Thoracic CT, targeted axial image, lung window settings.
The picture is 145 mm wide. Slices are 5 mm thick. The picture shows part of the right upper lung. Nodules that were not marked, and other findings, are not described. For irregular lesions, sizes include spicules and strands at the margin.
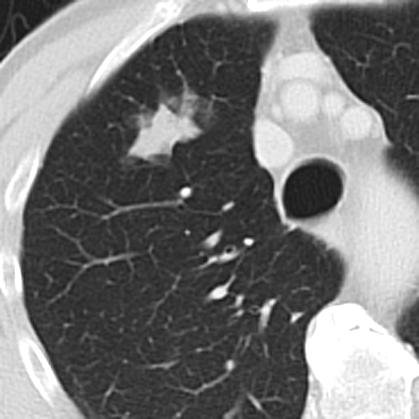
- Findings: A cluster of touching nodules or irregular nodule is seen in the right upper zone, surrounded by aerated lung; it measures about 30 x 17 mm on this slice.